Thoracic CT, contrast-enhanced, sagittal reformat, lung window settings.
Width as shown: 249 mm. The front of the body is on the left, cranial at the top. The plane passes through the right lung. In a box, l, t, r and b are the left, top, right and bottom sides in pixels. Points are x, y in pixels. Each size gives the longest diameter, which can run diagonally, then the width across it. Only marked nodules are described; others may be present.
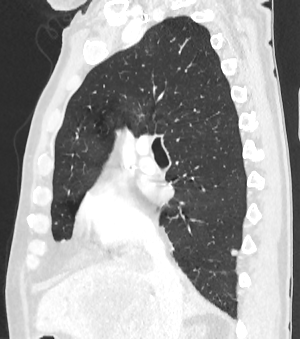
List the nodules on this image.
There are two pulmonary nodules on this plane. (1) Lung nodule, 3 mm, in the lower zone of the right lung, anterior, at (55, 222). (2) Solid lung nodule, 6 mm, in the right basal zone, posteriorly, within l=231, t=249, r=237, b=255.